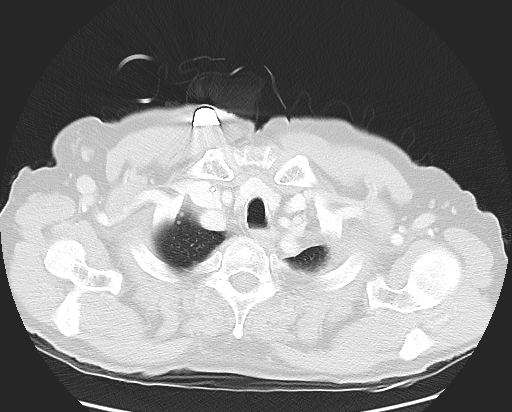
Chest CT, six axial slices from top to bottom, lung window settings.
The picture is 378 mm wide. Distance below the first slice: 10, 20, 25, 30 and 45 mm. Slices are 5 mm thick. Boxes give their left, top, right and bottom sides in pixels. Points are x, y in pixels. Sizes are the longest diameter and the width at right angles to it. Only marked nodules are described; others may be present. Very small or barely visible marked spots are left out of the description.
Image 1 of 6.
There are two pulmonary nodules on this slice. (1) 4 mm nodule in the right apical zone, at (179, 223). (2) Nodule, 4 mm, in the apical zone of the right lung, abutting the pleura, at (182, 214).
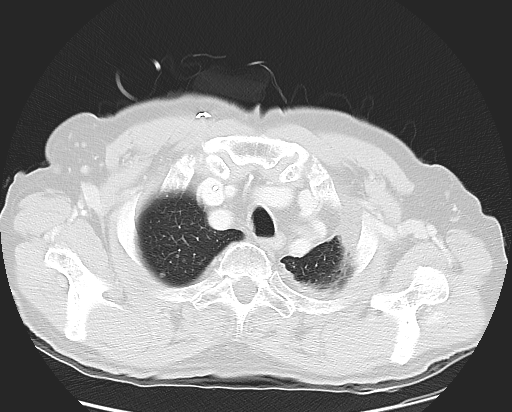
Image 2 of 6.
There is a nodule in the apical zone of the right lung, posterior, measuring about 4 mm. Location on the image: (162, 275).
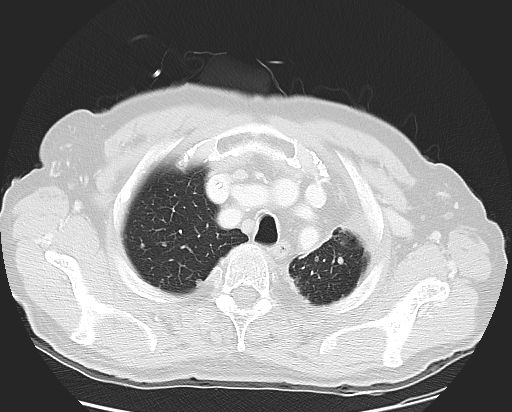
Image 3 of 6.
There are five pulmonary nodules on this slice. (1) 4 mm nodule in the right apical lung, at (142, 245). (2) 4 mm nodule in the right apical zone, away from the chest wall, at (163, 244). (3) Nodule, 6 mm, in the right apical zone, posteriorly, against the mediastinum or hilum, within left=196, top=278, right=202, bottom=285. (4) Nodule, 5 mm, in the left lung, within left=313, top=256, right=319, bottom=261. (5) 5 mm nodule in the left lung, surrounded by aerated lung, within left=337, top=258, right=343, bottom=264.
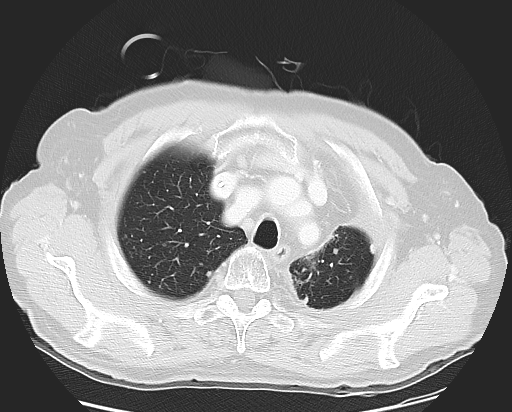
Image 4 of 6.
This slice shows three pulmonary nodules. (1) Nodule, 5 x 3 mm, in the right apical lung, posterior, against the mediastinum or hilum, at (208, 274). (2) Nodule, 4 mm, in the left lung, at (335, 250). (3) 7 x 5 mm nodule in the left lung, at (372, 248).
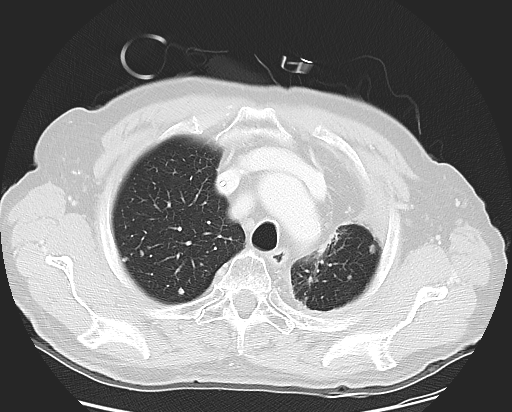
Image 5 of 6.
This slice shows four pulmonary nodules. (1) 4 mm nodule in the upper zone of the right lung, posterior, against the costal pleura, at (125, 260). (2) 6 mm nodule in the upper zone of the right lung, posteriorly, close to the pleura, within left=178, top=287, right=184, bottom=294. (3) 4 mm nodule in the left lung, at (349, 277). (4) 8 x 6 mm nodule in the left lung, within left=369, top=244, right=376, bottom=254.
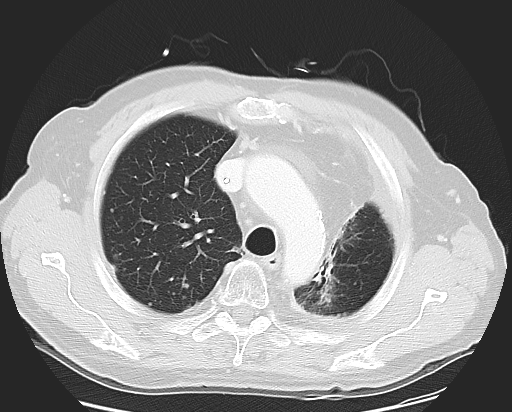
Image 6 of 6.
At least six nodules are seen on this slice. (1) Nodule, 4 mm, in the right upper lung, close to the pleura, at (110, 209). (2) 4 x 2 mm nodule in the upper zone of the right lung, posterior, in contact with the chest wall pleura, at (150, 304). (3) 3 mm nodule in the right upper lung, posterior, at (185, 297). (4) 4 mm nodule in the right upper lung, posteriorly, at (187, 286). (5) 4 mm nodule in the right upper zone, posteriorly, against the mediastinum or hilum, at (214, 278). (6) Irregular nodule or cluster of touching nodules, 7 x 4 mm, in the left lung, posterior, abutting the pleura, within left=337, top=313, right=346, bottom=316.
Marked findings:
These slices show multiple nodules in both lungs.